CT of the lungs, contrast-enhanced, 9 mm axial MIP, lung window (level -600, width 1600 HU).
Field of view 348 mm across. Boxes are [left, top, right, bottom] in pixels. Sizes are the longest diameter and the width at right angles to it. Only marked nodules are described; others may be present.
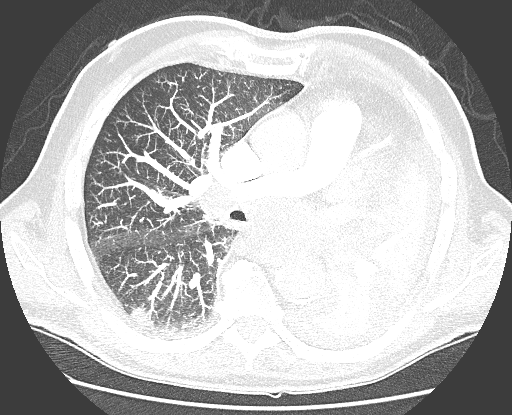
Findings: Solid nodule in the right lung, posteriorly, about 17 by 12 mm. Position: [130, 307, 151, 327].
Conclusion: 17 mm solid nodule in the right lung.